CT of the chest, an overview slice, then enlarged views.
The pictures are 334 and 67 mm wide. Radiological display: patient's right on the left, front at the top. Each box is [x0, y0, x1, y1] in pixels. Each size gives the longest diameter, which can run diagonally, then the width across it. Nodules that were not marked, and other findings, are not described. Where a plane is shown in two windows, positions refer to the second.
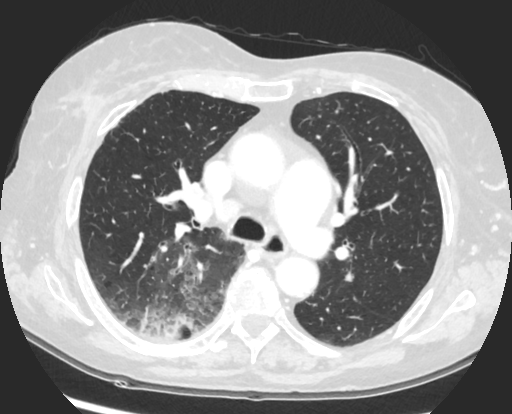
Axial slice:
This slice shows a solid pulmonary nodule of about 7 mm in the left lung, posteriorly, surrounded by aerated lung. Location on the image: [344, 273, 353, 282].
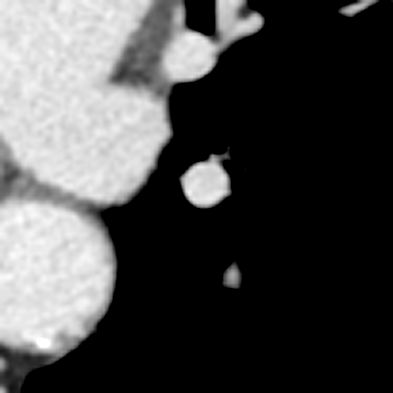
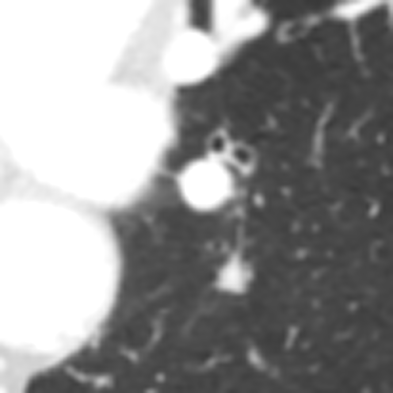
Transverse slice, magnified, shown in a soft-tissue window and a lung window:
Solid pulmonary nodule in the left lung, away from the chest wall, about 7 mm. It lies within [214, 259, 251, 297].
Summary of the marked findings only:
Solid pulmonary nodule in the left lung, up to 7 mm on these images.